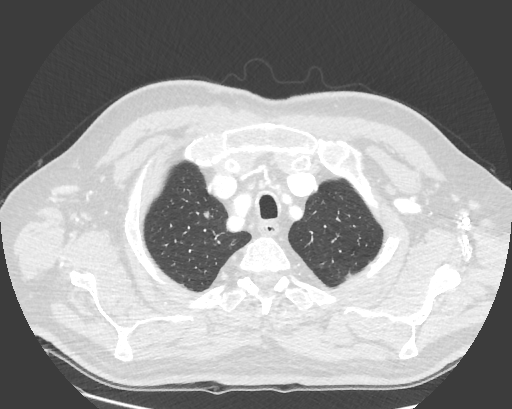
CT of the lungs, contrast-enhanced, an overview slice, then enlarged views.
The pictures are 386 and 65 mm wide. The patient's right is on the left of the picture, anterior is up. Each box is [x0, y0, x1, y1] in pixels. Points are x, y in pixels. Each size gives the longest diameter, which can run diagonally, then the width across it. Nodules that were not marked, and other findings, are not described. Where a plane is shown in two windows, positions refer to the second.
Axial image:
Nodule in the right upper lobe, surrounded by aerated lung, about 0.6 x 0.4 cm. Position: (207, 214).
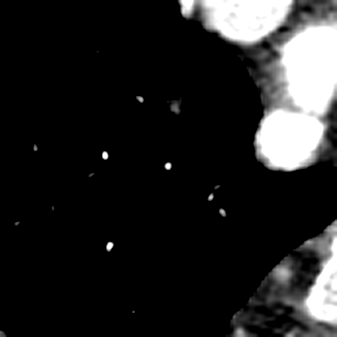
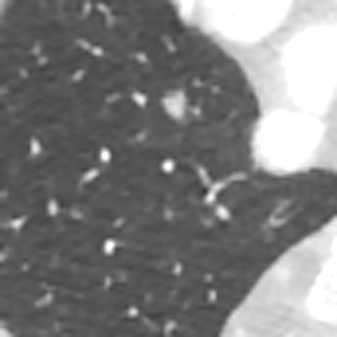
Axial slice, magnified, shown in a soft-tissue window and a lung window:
Nodule in the right upper lobe, away from the chest wall, about 0.6 x 0.4 cm. Location on the image: [165, 90, 187, 124].
Summary: Nodule in the right upper lobe, up to 0.6 cm on these images.